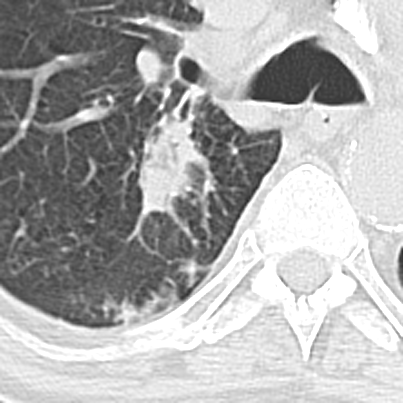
Thoracic CT, series of five enlarged axial images, cranial to caudal, lung window settings.
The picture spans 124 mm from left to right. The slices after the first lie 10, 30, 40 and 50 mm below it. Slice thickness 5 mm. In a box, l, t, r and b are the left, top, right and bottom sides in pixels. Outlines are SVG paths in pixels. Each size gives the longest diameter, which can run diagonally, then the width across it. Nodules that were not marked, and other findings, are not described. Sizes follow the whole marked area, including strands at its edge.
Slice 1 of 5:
There are three pulmonary lesions on this slice. (1) Solid nodule, 12 x 7 mm, outline M157 301H147L141 309L136 305H126L122 315L128 322H136L138 318L149 320L157 310Z. (2) 32 x 20 mm solid mass, outline M187 120H175L161 131L140 173L146 213L168 208L174 195L188 192L192 162L203 170L211 168L208 158L196 149L193 124Z. (3) Nodule, 6 mm, outline M197 261L184 266L183 272L188 275L198 274Z.
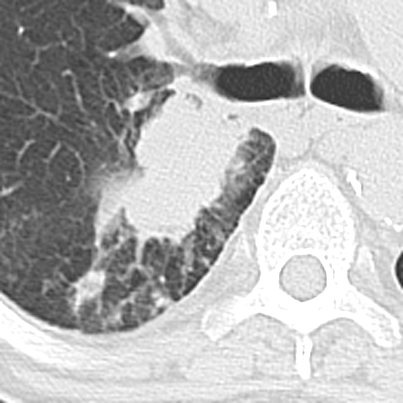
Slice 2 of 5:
Three lesions are seen on this slice. (1) 15 x 8 mm solid nodule, close to the pleura, outline M105 272L93 269L83 276L76 290L77 313L83 304L99 297L106 290Z. (2) Solid nodule, 5 mm, close to the pleura, within l=158, t=298, r=170, b=308. (3) 59 x 41 mm solid mass, outline M248 123L228 118L217 105L198 104L188 81L177 80L140 137L138 167L116 174L107 188L98 243L118 213L140 239L186 241L197 217L221 197Z.
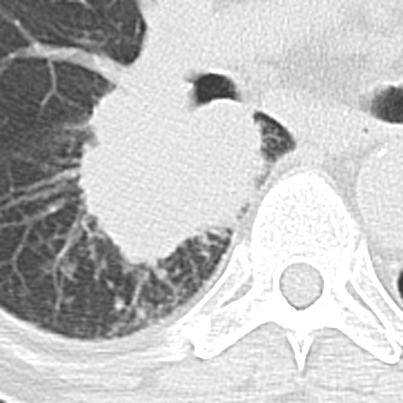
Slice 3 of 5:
This slice shows three pulmonary lesions. (1) 4 mm nodule, close to the pleura, within l=116, t=298, r=126, b=311. (2) Nodule, 4 mm, against the mediastinum or hilum, within l=138, t=307, r=147, b=320. (3) Solid mass, 61 x 60 mm, abutting the mediastinal or hilar structures, outline M108 89L89 108L96 142L80 150V192L110 249L161 279L163 264L181 244L233 232L266 174V143L255 119L231 102L176 114L150 96Z.
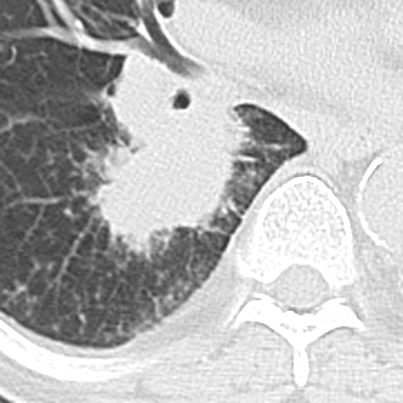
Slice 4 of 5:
Solid mass in the lung, abutting the mediastinal or hilar structures, about 63 x 48 mm. Its edge follows M131 53L111 109L135 150L121 147L107 161L98 208L131 250L147 255L159 235L206 227L244 154L246 128L235 112Z.
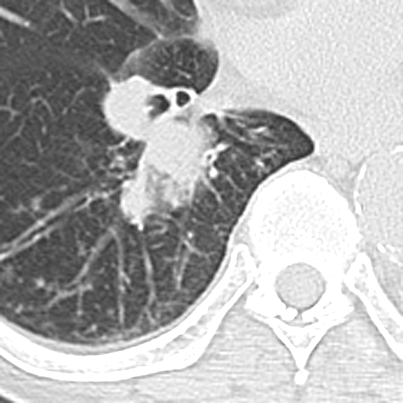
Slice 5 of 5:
This slice shows an irregular mass or group of merging nodules of about 42 x 31 mm in the lung. Its edge follows M123 87L107 119L147 144L122 196L139 221L153 211L148 173L170 178L165 197L178 206L173 184L197 177L211 134L196 118L157 125L150 98Z.
Conclusion: These slices show multiple lesions.